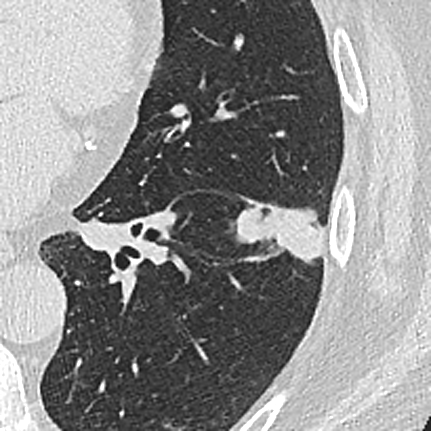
CT of the chest, magnified axial slice, lung window.
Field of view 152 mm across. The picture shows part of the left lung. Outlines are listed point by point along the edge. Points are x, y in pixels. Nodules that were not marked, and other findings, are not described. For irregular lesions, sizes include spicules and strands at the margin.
There is a solid mass in the left lung, measuring about 33 x 19 mm. Its edge follows 235,221 238,238 251,245 263,239 278,239 308,262 321,254 323,232 310,225 314,220 311,212 272,208 262,220 262,207 256,205 241,212.